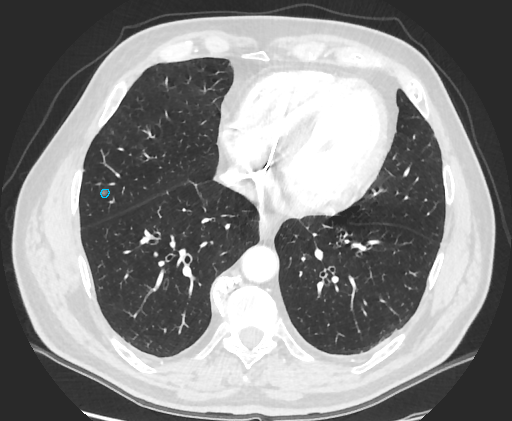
CT of the chest, axial slice at the level of the lower lung zones, lung window (level -550, width 1400 HU).
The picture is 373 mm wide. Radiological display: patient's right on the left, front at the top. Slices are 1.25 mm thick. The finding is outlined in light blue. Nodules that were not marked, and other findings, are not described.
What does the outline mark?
Nodule in the right lower lung, away from the chest wall, about 0.6 x 0.5 cm.